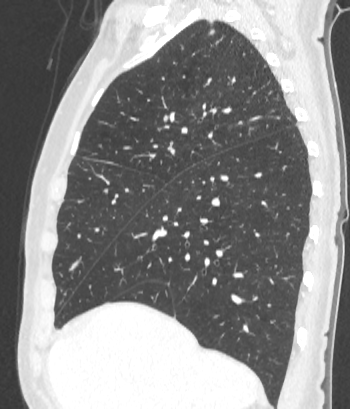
CT of the chest, sagittal reformat, lung window settings.
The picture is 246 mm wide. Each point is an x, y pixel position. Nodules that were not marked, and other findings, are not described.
Description: A nodule is seen in the lung; it measures about 0.4 x 0.3 cm on this plane. It lies at (212, 31).
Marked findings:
0.4 cm nodule in the lung.